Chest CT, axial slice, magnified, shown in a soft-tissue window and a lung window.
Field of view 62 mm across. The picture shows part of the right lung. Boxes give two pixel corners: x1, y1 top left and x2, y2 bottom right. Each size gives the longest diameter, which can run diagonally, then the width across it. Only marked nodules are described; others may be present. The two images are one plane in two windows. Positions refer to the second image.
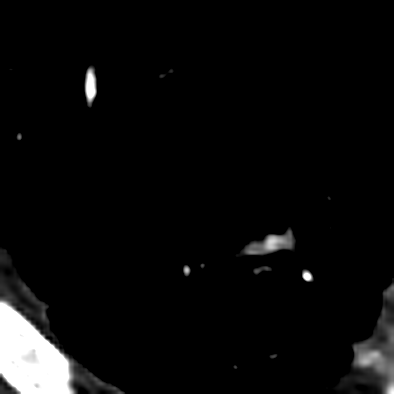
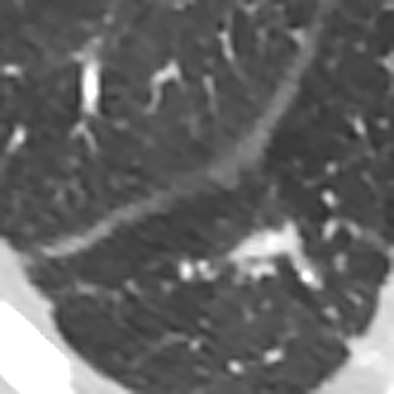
Description: A solid lesion is seen in the right lung, away from the chest wall; it measures about 11 x 6 mm on this slice. Location on the image: x1=233 y1=223 x2=298 y2=260.
IMPRESSION: Right lung: solid lesion, 11 mm.